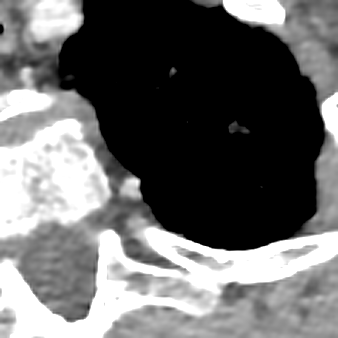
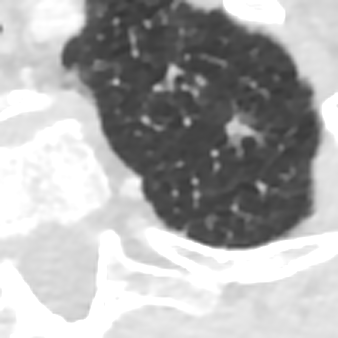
Chest CT, magnified axial slice, shown in a soft-tissue window and a lung window.
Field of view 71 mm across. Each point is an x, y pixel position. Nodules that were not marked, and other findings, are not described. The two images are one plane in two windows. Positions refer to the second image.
Findings: This slice shows at least two nodules. (1) Subsolid nodule, 8 by 5 mm, at (168, 85). (2) 9 by 7 mm cluster of touching nodules or irregular nodule, at (239, 129).
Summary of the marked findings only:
Multiple pulmonary nodules, up to 9 mm here.